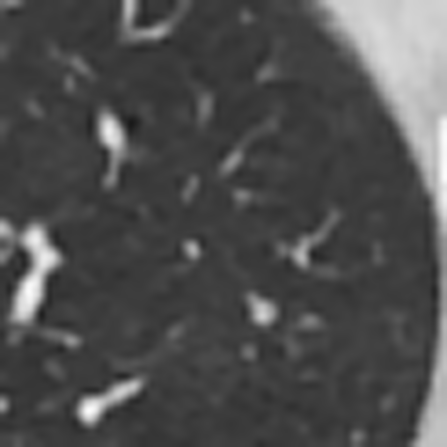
Chest CT, magnified axial image, lung window settings.
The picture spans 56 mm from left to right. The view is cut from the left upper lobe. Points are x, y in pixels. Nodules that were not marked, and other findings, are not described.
There is a nodule in the left upper lobe, away from the chest wall, measuring about 4 mm. It lies at (269, 315).